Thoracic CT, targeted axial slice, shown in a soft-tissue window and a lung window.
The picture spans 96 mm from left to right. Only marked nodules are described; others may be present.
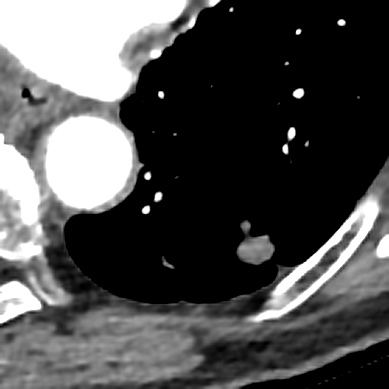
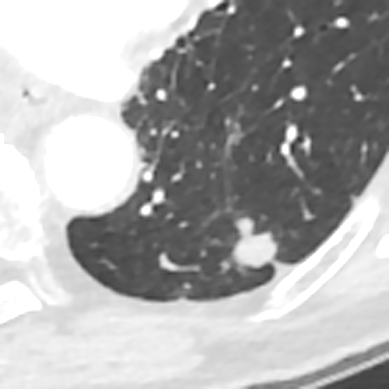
- Findings: There is a solid nodule in the lung, peripheral, measuring about 1.4 x 1.2 cm.
- Appearance: It is dense throughout, with no ground-glass part.